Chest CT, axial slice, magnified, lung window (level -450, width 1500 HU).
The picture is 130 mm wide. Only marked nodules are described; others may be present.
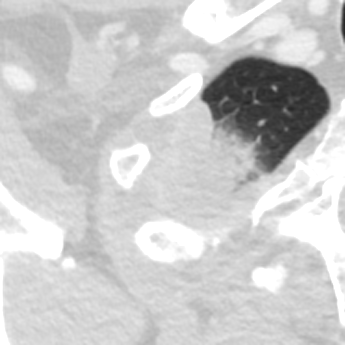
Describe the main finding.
Solid mass in the lung, about 4.6 x 4.0 cm.